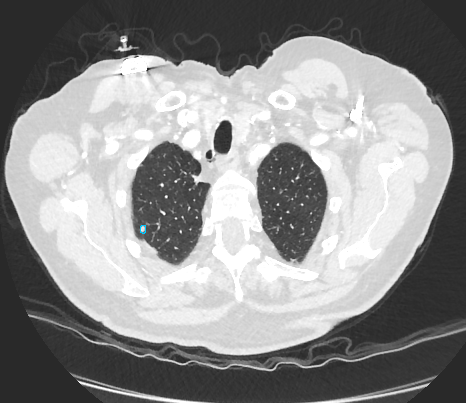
Chest CT with intravenous contrast, axial image, lung window (level -550, width 1400 HU).
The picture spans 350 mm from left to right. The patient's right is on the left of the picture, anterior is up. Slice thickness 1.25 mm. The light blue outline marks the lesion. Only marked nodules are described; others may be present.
This slice shows a pulmonary nodule of about 5 x 3 mm in the upper zone of the right lung, posteriorly, subpleural.